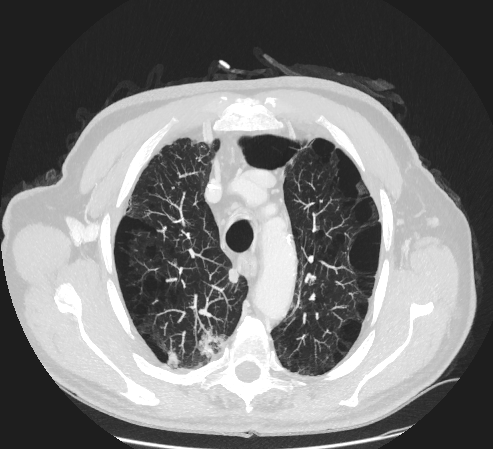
CT of the chest with intravenous contrast, axial MIP over 10 mm, lung window settings.
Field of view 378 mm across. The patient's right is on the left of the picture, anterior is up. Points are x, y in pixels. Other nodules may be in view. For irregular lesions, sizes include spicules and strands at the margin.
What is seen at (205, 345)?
Cluster of touching nodules or irregular nodule in the right upper zone, posteriorly, about 2.2 x 1.6 cm.
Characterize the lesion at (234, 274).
Solid nodule, about 1.3 x 1.0 cm.
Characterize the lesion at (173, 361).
Solid nodule in the right upper lung, posteriorly, about 1.5 x 1.0 cm.